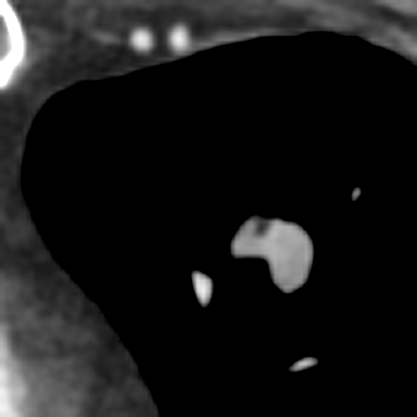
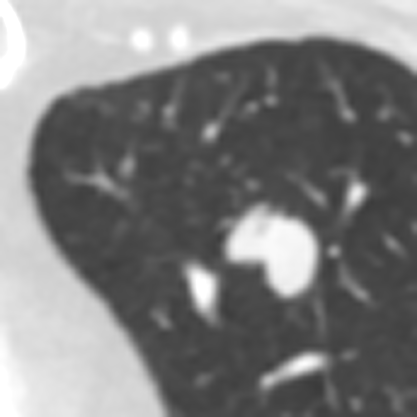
Chest CT, targeted transverse slice, mediastinal window, then lung window.
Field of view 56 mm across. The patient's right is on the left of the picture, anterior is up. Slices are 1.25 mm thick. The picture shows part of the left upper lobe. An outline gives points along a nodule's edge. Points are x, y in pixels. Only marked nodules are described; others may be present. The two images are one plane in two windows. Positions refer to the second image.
On this image: A solid nodule is seen in the left upper lobe, surrounded by aerated lung; it measures about 12 x 9 mm on this slice. It is dense throughout, with no ground-glass part. Its outline runs through 252,220 233,245 234,260 259,266 281,293 298,294 319,263 309,230 276,218.
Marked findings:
Left upper lobe: solid nodule, 12 mm.